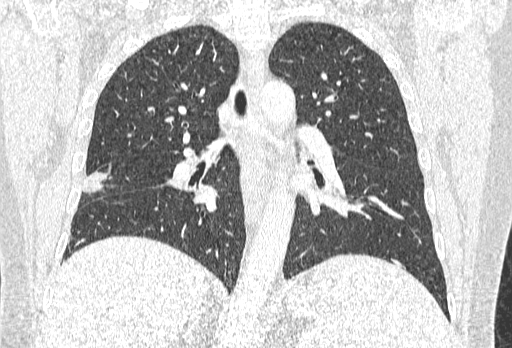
Thoracic CT, coronal reformatted image, lung window.
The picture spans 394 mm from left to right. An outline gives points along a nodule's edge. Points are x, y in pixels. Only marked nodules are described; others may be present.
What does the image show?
This plane shows a solid nodule of about 23 by 15 mm in the right mid lung.
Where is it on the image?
Its outline runs through (107, 173) (101, 173) (97, 169) (93, 173) (85, 177) (84, 186) (82, 189) (84, 191) (87, 191) (90, 195) (93, 194) (103, 186) (101, 181) (107, 177).